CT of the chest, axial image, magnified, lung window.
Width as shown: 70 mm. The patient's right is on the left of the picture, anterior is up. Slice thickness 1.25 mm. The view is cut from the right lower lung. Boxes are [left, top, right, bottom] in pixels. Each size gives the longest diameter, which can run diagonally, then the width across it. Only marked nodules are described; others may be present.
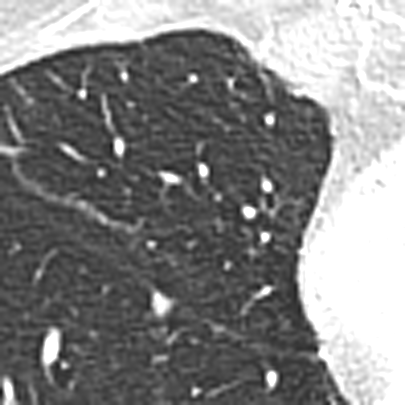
- Findings: This slice shows a nodule of about 4 mm in the lower zone of the right lung.
- Position: Its bounding box is [153, 295, 173, 314].